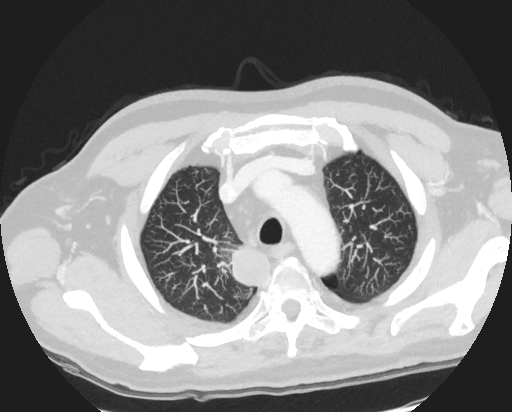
Thoracic CT, contrast-enhanced, 8 mm axial MIP, lung window settings.
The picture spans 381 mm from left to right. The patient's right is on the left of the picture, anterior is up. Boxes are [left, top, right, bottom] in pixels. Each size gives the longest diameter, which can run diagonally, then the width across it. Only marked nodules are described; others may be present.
{"findings": "A solid mass is seen in the right upper lobe; it measures about 33 by 28 mm on this projection.", "position": "Its bounding box is [232, 246, 270, 286].", "impression": "Right upper lobe: solid mass, 33 mm."}